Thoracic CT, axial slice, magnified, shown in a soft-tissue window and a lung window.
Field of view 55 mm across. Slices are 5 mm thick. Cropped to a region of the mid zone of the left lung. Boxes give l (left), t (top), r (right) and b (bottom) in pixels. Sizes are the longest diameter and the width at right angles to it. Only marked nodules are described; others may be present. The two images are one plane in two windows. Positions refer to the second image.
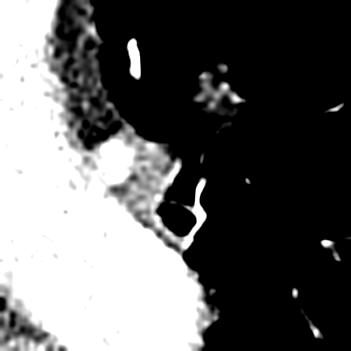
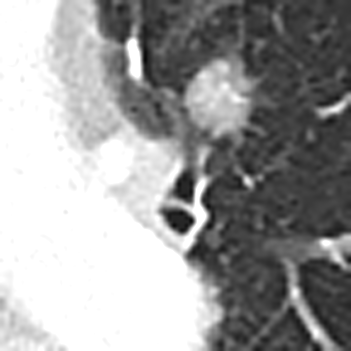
FINDINGS: This slice shows a solid nodule of about 12 x 10 mm in the left mid lung. Its bounding box is l=190, t=63, r=252, b=140.
Summary: Solid nodule in the mid zone of the left lung, 12 mm.